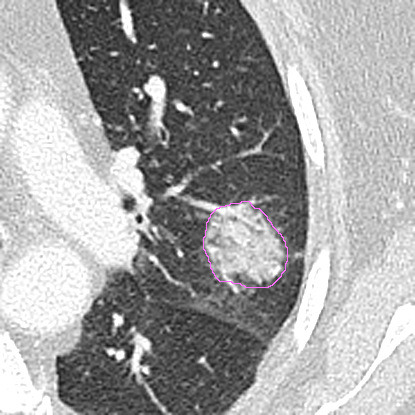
Chest CT, axial image, magnified, lung window.
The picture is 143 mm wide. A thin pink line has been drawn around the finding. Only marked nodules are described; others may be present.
Findings: A solid mass is seen in the lung; it measures about 3.1 x 2.6 cm on this slice.